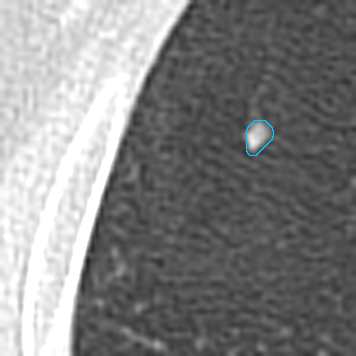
CT of the chest, targeted axial slice, lung window settings.
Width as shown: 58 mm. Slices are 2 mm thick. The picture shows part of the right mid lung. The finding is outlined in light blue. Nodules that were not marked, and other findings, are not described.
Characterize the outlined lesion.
This slice shows a nodule of about 6 by 4 mm in the right mid zone, away from the chest wall.